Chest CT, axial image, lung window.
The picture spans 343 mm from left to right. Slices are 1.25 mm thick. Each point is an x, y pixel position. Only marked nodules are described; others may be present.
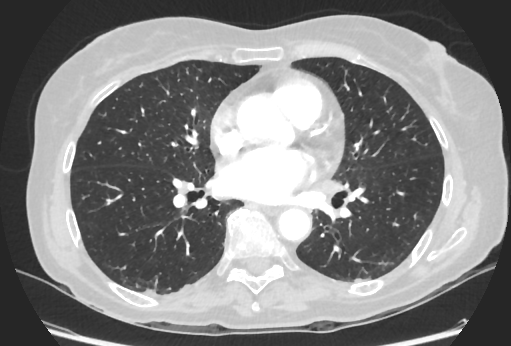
A solid lesion is seen in the mid zone of the left lung; it measures about 1.3 x 0.9 cm on this slice. Location on the image: (329, 187).